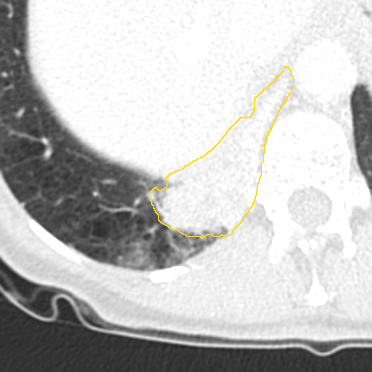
CT of the lungs, enlarged axial image, lung window (level -550, width 1400 HU).
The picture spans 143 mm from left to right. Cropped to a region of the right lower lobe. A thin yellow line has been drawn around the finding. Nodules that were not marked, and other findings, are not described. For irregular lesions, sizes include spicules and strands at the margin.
Description: Solid lung mass in the right lower lobe, about 7.6 x 3.3 cm.